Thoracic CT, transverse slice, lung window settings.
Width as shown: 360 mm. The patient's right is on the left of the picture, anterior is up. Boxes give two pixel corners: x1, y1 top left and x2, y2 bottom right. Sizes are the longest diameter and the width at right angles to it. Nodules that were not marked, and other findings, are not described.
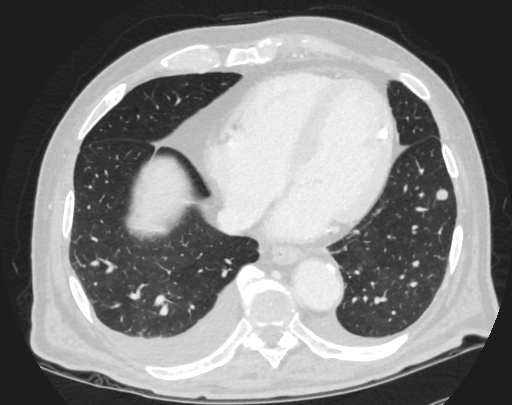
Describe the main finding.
This slice shows a nodule of about 8 mm in the left lower lung, subpleural.
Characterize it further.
It lies about 4 mm from the chest wall pleura.
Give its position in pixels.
Location on the image: x1=436 y1=190 x2=447 y2=200.